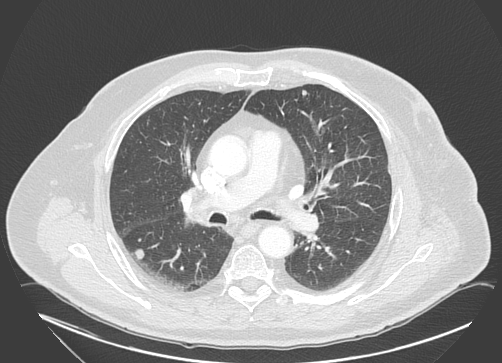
CT of the chest, contrast-enhanced, series of six axial images, cranial to caudal, lung window.
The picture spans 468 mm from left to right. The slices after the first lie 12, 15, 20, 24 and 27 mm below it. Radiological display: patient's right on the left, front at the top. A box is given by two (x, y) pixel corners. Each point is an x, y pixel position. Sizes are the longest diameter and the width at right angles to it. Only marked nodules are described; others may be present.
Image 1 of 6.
This slice shows three pulmonary nodules. (1) Lung nodule, 0.3 x 0.3 cm, in the mid zone of the right lung, posterior, at (139, 240). (2) 1.0 x 0.9 cm solid lung nodule in the right mid zone, posterior, within (135, 249)-(144, 259). (3) 0.6 x 0.5 cm lung nodule in the mid zone of the left lung, anteriorly, peripheral, at (305, 92).
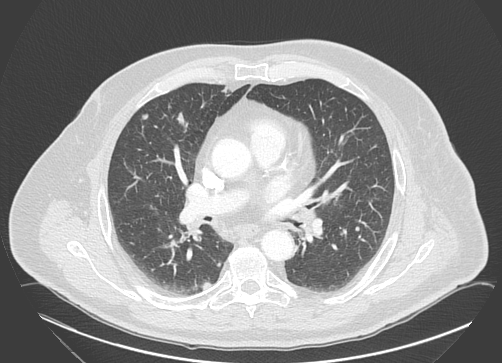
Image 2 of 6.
Five nodules are seen on this slice. (1) Lung nodule, 0.6 x 0.5 cm, in the right mid lung, anterior, within (142, 115)-(148, 119). (2) 1.2 x 0.6 cm solid lung nodule in the mid zone of the right lung, anterior, away from the chest wall, within (178, 113)-(184, 125). (3) Solid lung nodule, 0.9 x 0.6 cm, in the mid zone of the right lung, posteriorly, within (203, 282)-(211, 290). (4) 0.5 x 0.4 cm lung nodule in the right mid lung, posterior, against the mediastinum or hilum, at (219, 265). (5) Lung nodule, 0.4 x 0.4 cm, in the mid zone of the left lung, surrounded by aerated lung, at (357, 229).
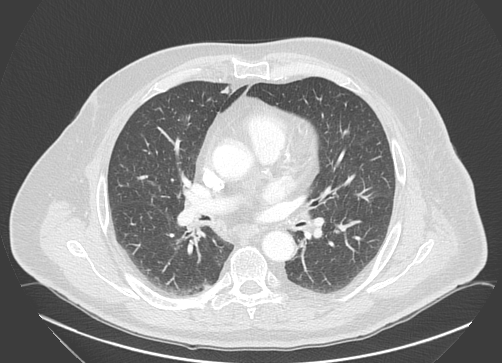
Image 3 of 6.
This slice shows a solid lung nodule of about 0.6 x 0.4 cm in the mid zone of the right lung, posteriorly. This slice passes near its lower edge. Location on the image: (205, 286)-(211, 290).
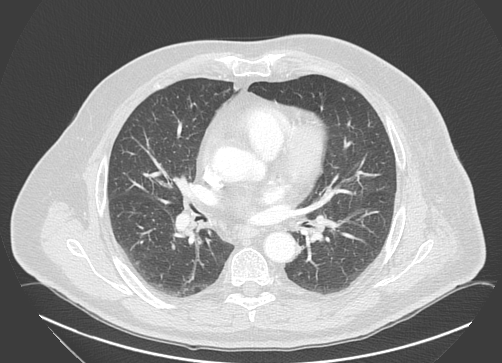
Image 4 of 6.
Two nodules are seen on this slice. (1) Lung nodule, 0.4 x 0.4 cm, in the mid zone of the right lung, posterior, at (137, 263). (2) Lung nodule, 0.5 x 0.4 cm, in the mid zone of the right lung, posterior, at (174, 246).
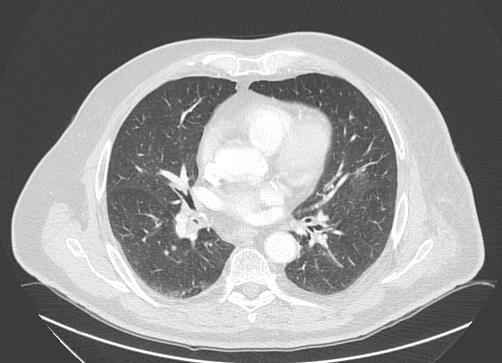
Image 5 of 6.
There are two pulmonary nodules on this slice. (1) Lung nodule, 0.5 x 0.4 cm, in the right mid lung, posterior, away from the chest wall, at (166, 253). (2) 0.4 x 0.4 cm lung nodule in the mid zone of the right lung, posterior, at (174, 247).
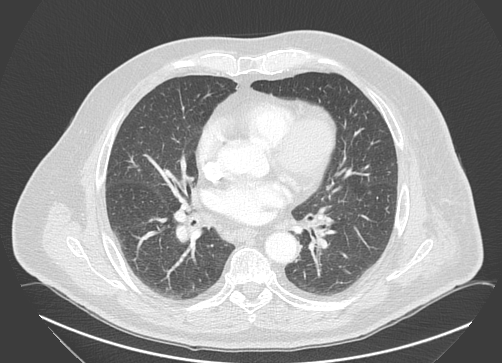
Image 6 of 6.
There is a lung nodule in the left lung, measuring about 0.4 x 0.3 cm. It is larger on the slices below. Position: (369, 193).
Conclusion: Multiple pulmonary nodules in both lungs.